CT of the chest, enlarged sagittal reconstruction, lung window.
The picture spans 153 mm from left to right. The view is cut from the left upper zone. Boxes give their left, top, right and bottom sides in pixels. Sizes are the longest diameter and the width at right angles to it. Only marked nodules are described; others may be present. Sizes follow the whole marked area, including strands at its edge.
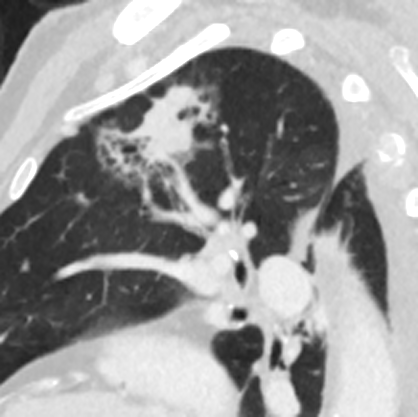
This plane shows a group of merging nodules or irregular mass of about 33 x 24 mm in the upper zone of the left lung. It is dense throughout, with no ground-glass part. Position: left=121, top=93, right=199, bottom=157.